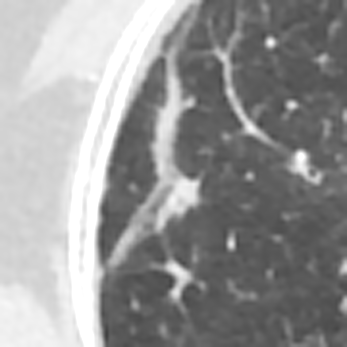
Thoracic CT, four enlarged axial slices from top to bottom, lung window settings.
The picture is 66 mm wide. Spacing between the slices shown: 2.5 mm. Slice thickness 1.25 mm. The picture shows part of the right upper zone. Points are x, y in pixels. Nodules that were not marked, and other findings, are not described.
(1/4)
This slice shows a solid lesion of about 11 x 6 mm in the upper zone of the right lung.
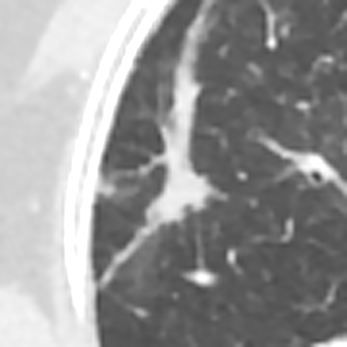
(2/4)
Solid lesion in the upper zone of the right lung, about 10 x 8 mm.
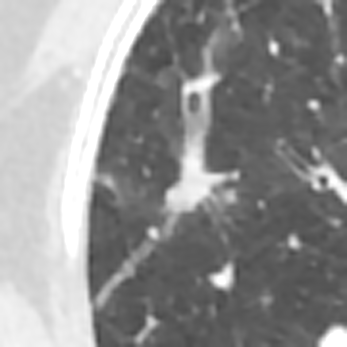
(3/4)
This slice shows a solid lesion of about 11 x 8 mm in the right upper zone. It is dense throughout, with no ground-glass part.
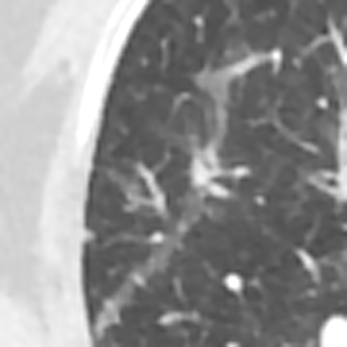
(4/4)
A solid lesion is seen in the upper zone of the right lung; it measures about 4 mm on this slice. It is larger on the slices above. It lies at (204, 175).
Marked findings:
Solid lesion in the upper zone of the right lung, up to 11 mm on these images.